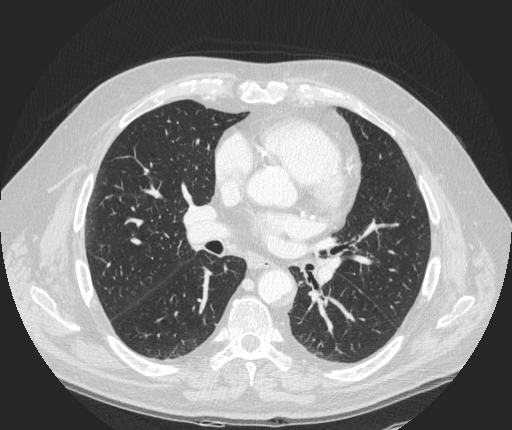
Thoracic CT, contrast-enhanced, six axial slices from top to bottom, lung window settings.
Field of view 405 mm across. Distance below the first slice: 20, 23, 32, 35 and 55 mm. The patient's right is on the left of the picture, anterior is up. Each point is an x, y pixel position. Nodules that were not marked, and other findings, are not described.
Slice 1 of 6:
No nodule is marked on this slice.
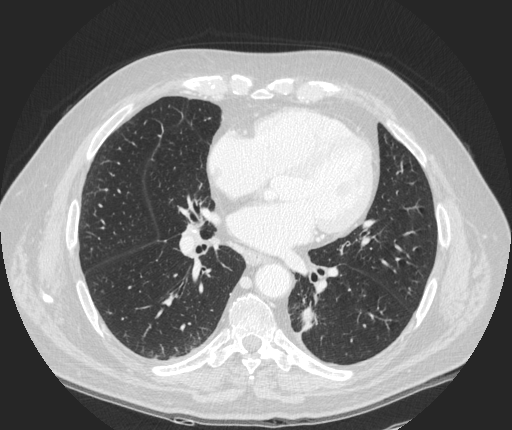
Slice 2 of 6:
There is a solid nodule in the left lung, posteriorly, measuring about 25 by 12 mm. Position: (308, 316).
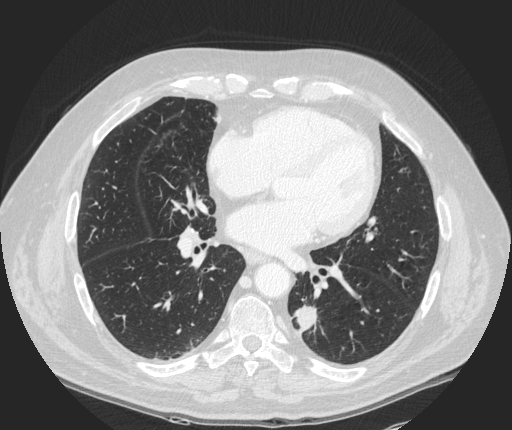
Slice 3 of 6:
It measures about 24 by 20 mm on this slice. It is dense throughout, with no ground-glass part. Location on the image: (307, 316).
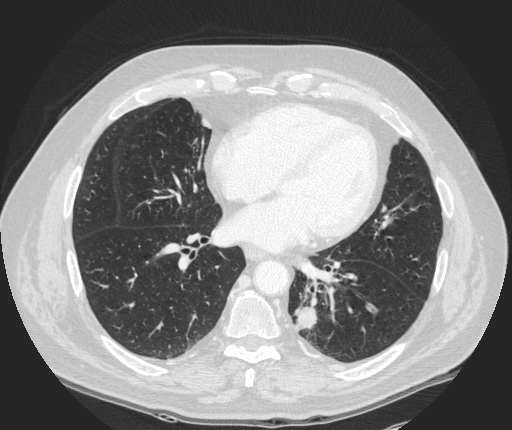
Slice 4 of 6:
About 20 by 19 mm here. It lies at (307, 318).
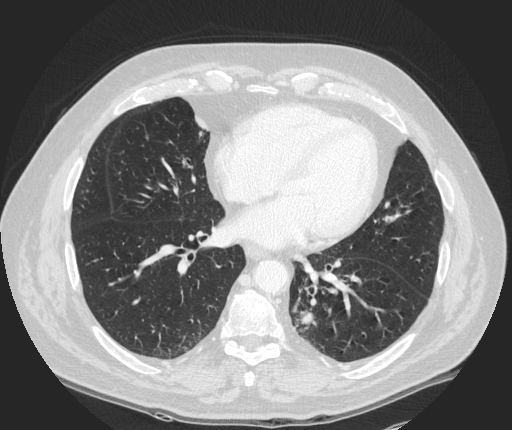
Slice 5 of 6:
It measures about 10 by 7 mm on this slice. It is larger on the slices above. It lies at (308, 319).
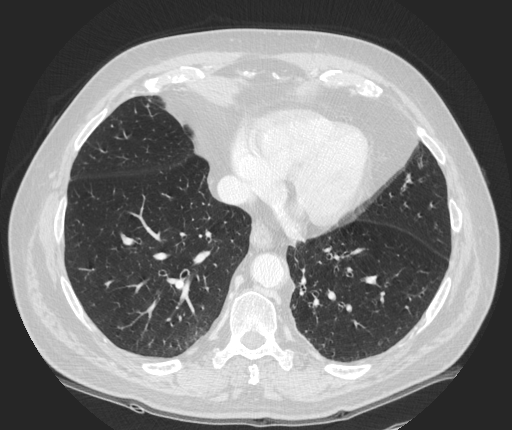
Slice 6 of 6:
No nodule is marked on this slice.
IMPRESSION: Solid nodule in the left lung. It is 24 by 20 mm at its widest and spans 20 mm craniocaudally.